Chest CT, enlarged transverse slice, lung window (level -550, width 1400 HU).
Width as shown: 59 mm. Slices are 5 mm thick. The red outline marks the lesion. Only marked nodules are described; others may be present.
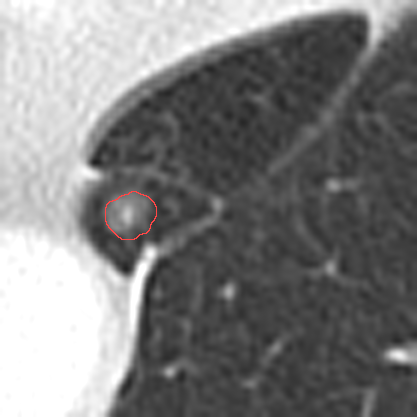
Description: There is a nodule in the lung, measuring about 7 mm.